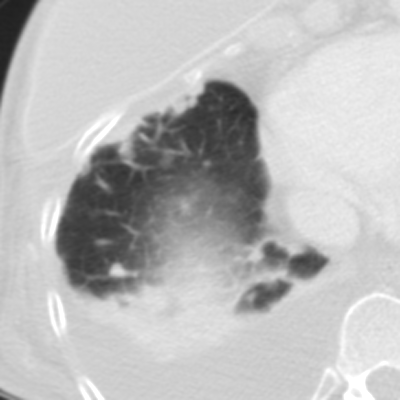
Thoracic CT, magnified transverse slice, lung window (level -450, width 1500 HU).
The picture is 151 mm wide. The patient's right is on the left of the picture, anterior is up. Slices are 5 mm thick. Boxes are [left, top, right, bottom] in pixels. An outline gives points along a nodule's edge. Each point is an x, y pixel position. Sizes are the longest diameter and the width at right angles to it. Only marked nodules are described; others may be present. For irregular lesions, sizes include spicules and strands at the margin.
- Findings: This slice shows at least four nodules. (1) Nodule, 9 by 7 mm, within [110, 262, 132, 280]. (2) 11 by 6 mm solid lesion, within [120, 135, 135, 162]. (3) Solid lesion, 16 by 8 mm, within [171, 81, 206, 115]. (4) Irregular nodule or cluster of touching nodules, 27 by 20 mm, outline 270,195 262,213 262,241 248,257 250,263 265,263 265,245 274,245 289,258 297,258 305,252.